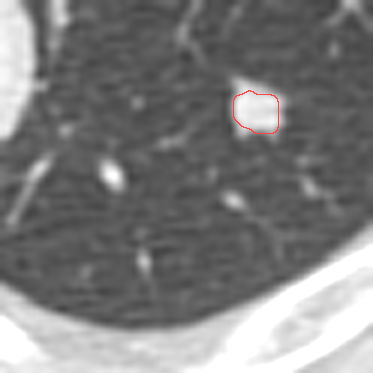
CT of the chest, enlarged axial slice, lung window (level -600, width 1600 HU).
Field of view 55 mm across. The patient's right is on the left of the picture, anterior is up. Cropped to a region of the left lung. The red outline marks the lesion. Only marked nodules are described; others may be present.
On this image: Solid nodule in the left lung, surrounded by aerated lung, about 7 mm.